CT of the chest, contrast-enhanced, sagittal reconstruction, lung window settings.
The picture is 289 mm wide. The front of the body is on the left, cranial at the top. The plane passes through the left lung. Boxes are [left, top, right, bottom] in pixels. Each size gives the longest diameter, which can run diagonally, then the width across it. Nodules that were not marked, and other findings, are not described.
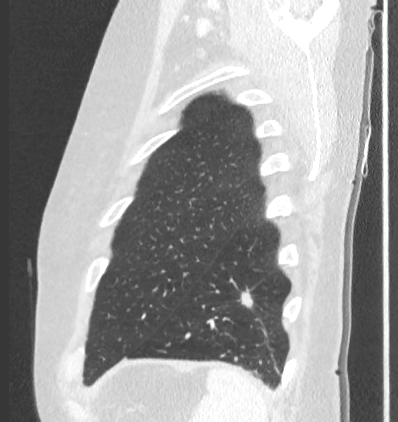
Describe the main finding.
This plane shows a solid nodule of about 14 x 10 mm in the lower zone of the left lung.
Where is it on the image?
Its bounding box is [240, 291, 253, 307].